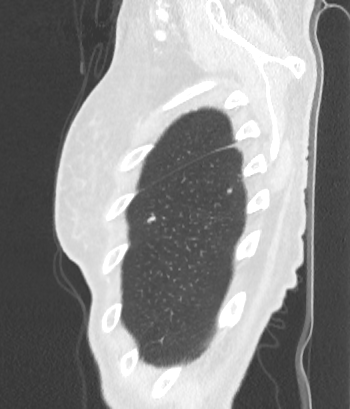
Thoracic CT, sagittal reformat, lung window settings.
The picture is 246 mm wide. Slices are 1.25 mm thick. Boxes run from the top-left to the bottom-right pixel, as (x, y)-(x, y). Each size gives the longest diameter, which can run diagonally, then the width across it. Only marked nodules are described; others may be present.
This plane shows a solid nodule of about 5 by 3 mm in the lung. It is dense throughout, with no ground-glass part. Location on the image: (148, 217)-(154, 221).